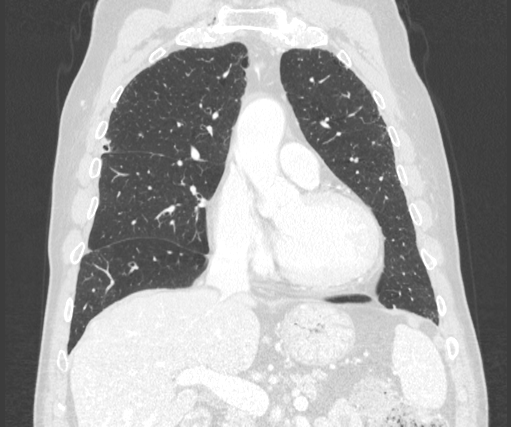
CT of the chest, coronal reformatted image, lung window (level -600, width 1600 HU).
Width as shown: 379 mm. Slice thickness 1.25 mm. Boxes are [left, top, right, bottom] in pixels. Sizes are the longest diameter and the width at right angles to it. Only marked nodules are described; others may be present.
- Findings: A lesion is seen in the right lung; it measures about 11 by 9 mm on this plane.
- Position: [101, 139, 111, 153].